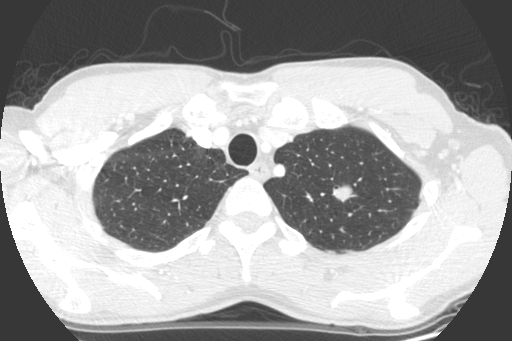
CT of the lungs, transverse slice, lung window (level -600, width 1500 HU).
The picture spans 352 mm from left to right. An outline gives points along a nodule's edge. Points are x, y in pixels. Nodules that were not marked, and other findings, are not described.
Findings: A solid lung nodule is seen in the upper zone of the left lung; it measures about 14 by 12 mm on this slice. Its edge follows 349,183 335,189 334,195 342,201 347,199 353,193 353,190.